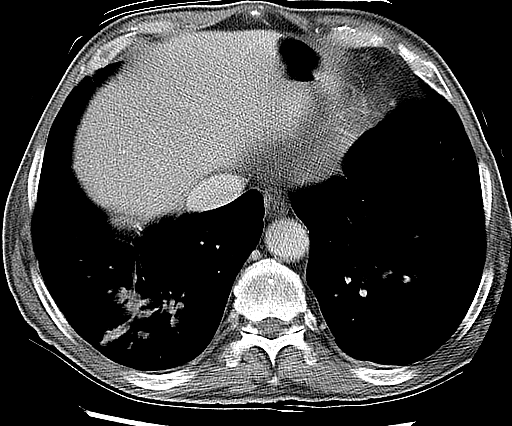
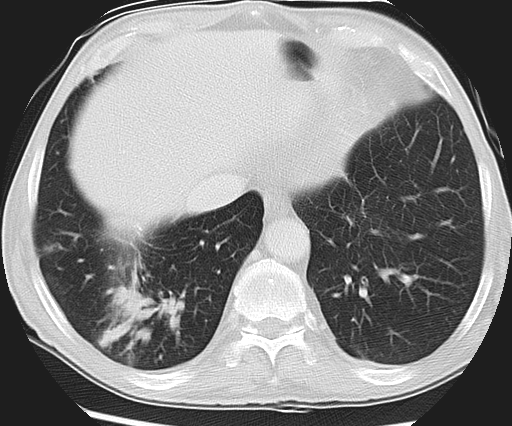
CT of the lungs, axial image through the lower lungs, shown in a soft-tissue window and a lung window.
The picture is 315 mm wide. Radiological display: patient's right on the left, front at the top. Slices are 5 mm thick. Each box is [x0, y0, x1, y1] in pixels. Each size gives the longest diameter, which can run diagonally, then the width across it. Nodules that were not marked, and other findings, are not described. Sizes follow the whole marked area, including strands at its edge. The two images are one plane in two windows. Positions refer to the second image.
FINDINGS: Lesion in the right lower lung, posterior, about 65 x 47 mm. Location on the image: [95, 284, 186, 355].
Conclusion: 65 mm lesion in the right lower zone.